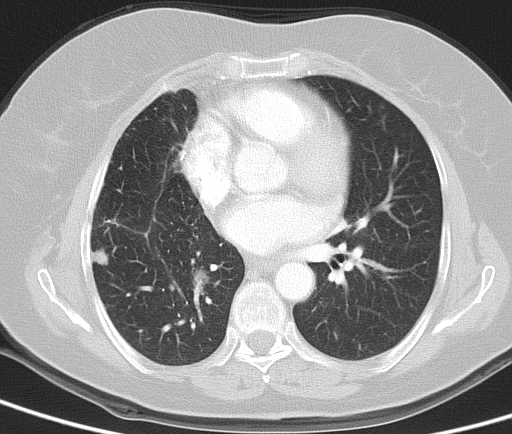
CT of the lungs, transverse slice, lung window (level -450, width 1500 HU).
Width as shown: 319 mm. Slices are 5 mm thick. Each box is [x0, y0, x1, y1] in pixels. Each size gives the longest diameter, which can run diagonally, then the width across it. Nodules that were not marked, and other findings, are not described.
Description: There are two pulmonary nodules on this slice. (1) 12 by 9 mm nodule in the lower zone of the right lung, against the costal pleura, within [93, 249, 109, 265]. (2) Solid nodule, 11 by 10 mm, in the right lower lobe, within [194, 270, 210, 285].
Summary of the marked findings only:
Multiple pulmonary nodules in the right lung, up to 12 mm here.